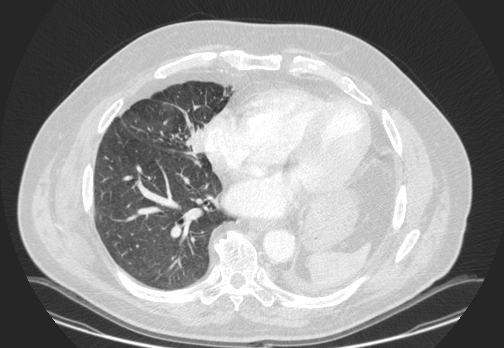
CT of the chest, axial image, lung window settings.
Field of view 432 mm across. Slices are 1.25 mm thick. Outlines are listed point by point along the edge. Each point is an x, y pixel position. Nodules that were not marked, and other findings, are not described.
This slice shows a solid mass of about 26 by 17 mm in the lung, anteriorly. It is larger on the slices below. Its outline runs through 205,126 203,128 201,128 198,125 196,129 193,128 192,129 192,134 186,143 186,145 191,148 194,154 204,151 203,135 205,130.